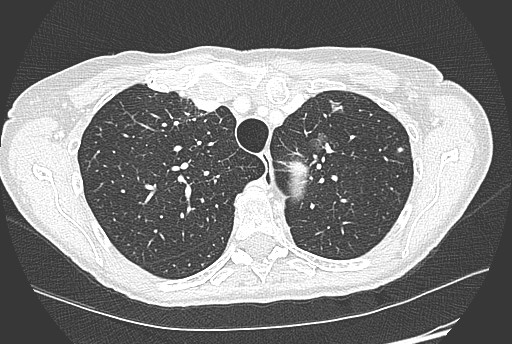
Chest CT, axial image through the upper lungs, lung window settings.
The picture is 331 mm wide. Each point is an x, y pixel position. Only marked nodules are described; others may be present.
On this image: This slice shows a nodule of about 4 mm in the upper zone of the left lung, peripheral. It lies about 4 mm from the chest wall pleura. It lies at (401, 149).
IMPRESSION: Left upper zone: nodule, 4 mm.